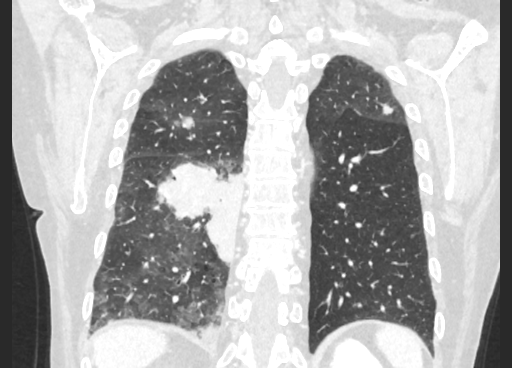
CT of the lungs, coronal reconstruction, lung window (level -550, width 1400 HU).
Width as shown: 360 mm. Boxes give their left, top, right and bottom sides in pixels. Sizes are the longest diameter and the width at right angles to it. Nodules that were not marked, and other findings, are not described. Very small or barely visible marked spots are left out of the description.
This plane shows at least two nodules. (1) Solid nodule, 9 x 6 mm, in the right lung, within left=182, top=119, right=194, bottom=127. (2) 7 mm solid nodule in the upper zone of the left lung, within left=384, top=105, right=392, bottom=113.